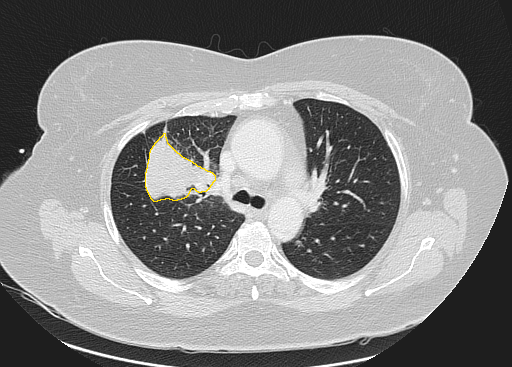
CT of the lungs with intravenous contrast, transverse slice, lung window (level -450, width 1500 HU).
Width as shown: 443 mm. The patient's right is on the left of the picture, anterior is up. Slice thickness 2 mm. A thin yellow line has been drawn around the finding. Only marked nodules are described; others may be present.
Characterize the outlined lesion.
There is an irregularly shaped solid lung mass in the right lung, measuring about 6.0 x 5.5 cm.